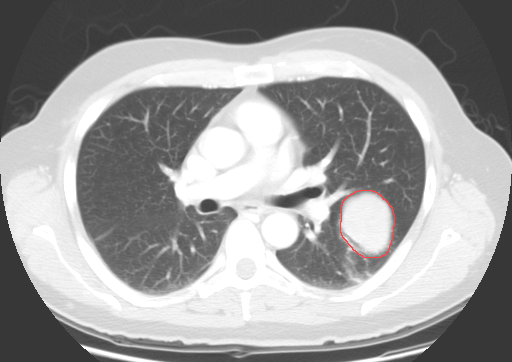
CT of the lungs, transverse slice, lung window.
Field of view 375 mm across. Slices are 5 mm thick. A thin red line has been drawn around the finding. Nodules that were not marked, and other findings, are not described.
There is a solid mass in the mid zone of the left lung, measuring about 5.0 x 4.1 cm. It is dense throughout, with no ground-glass part.